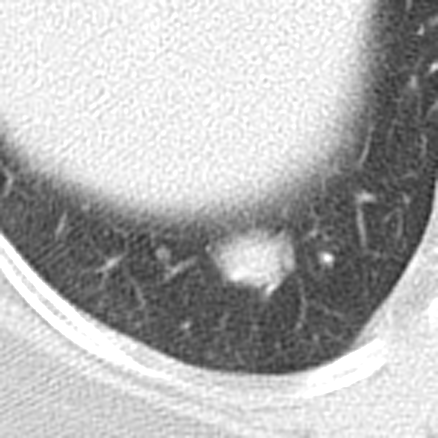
CT of the lungs, enlarged transverse slice, lung window.
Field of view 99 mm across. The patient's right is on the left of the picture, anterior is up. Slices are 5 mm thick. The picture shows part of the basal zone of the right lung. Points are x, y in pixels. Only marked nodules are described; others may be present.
FINDINGS: This slice shows two pulmonary nodules. (1) Nodule, 4 mm, in the right lung, at (165, 255). (2) 20 x 14 mm solid nodule in the right basal lung, surrounded by aerated lung, at (258, 259).
Impression: Multiple pulmonary nodules, up to 20 mm here.